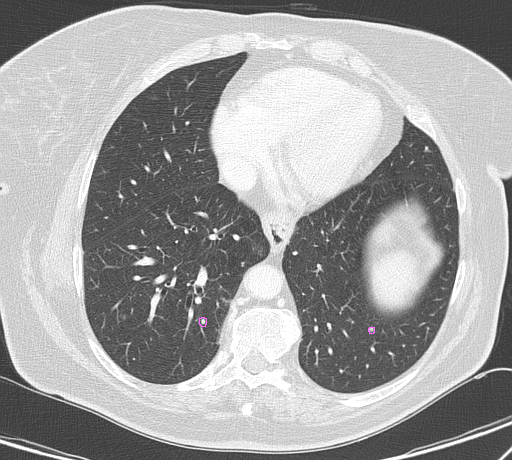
Thoracic CT, contrast-enhanced, axial slice, lung window settings.
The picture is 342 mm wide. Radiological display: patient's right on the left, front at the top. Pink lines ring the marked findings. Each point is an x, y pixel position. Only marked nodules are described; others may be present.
{"findings": "This slice shows two pulmonary nodules. (1) 0.5 x 0.4 cm pulmonary nodule in the right lower zone, posteriorly, surrounded by aerated lung, at (202, 321). (2) 0.4 x 0.3 cm pulmonary nodule in the basal zone of the left lung, posteriorly, away from the chest wall, at (371, 330).", "impression": "Two pulmonary nodules, one in each lung, the largest 0.5 cm on this slice."}